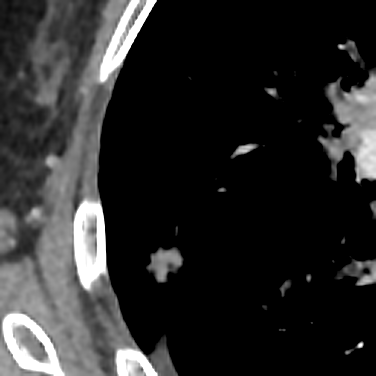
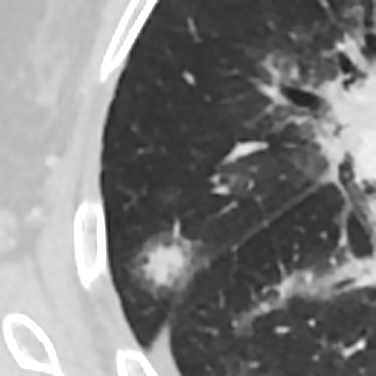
Thoracic CT, transverse slice, magnified, shown in a soft-tissue window and a lung window.
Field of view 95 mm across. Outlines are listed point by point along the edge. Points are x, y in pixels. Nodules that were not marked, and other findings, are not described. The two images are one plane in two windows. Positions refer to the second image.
This slice shows a part-solid nodule of about 18 x 15 mm in the lung, subpleural. Its solid component is about 11 mm across. On the soft-tissue window only the solid part remains visible. Outline: (182, 234) (152, 237) (133, 265) (134, 280) (158, 300) (180, 294) (193, 275) (196, 248) (192, 240).